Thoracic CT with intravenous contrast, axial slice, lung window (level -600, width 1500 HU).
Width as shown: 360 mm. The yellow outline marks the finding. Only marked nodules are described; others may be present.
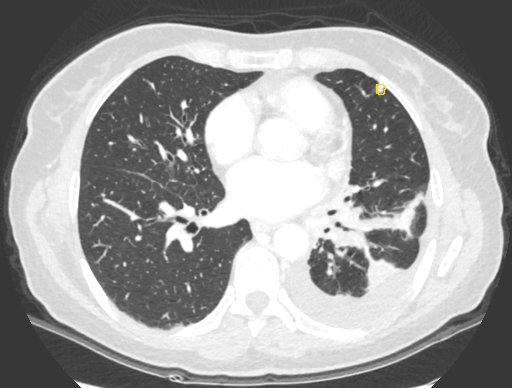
There is a nodule in the left lung, anteriorly, abutting the pleura, measuring about 6 mm.